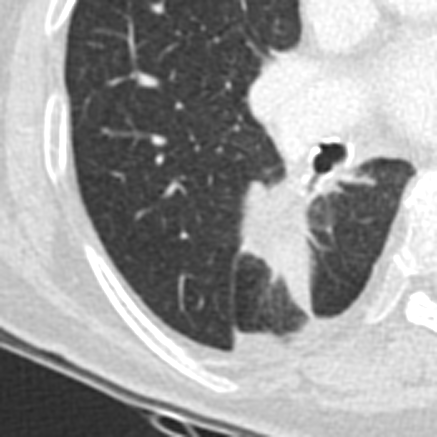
Thoracic CT, enlarged axial image, lung window settings.
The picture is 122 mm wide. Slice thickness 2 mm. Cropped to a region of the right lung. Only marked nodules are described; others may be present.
FINDINGS: Solid lung mass in the right lung, about 38 x 22 mm.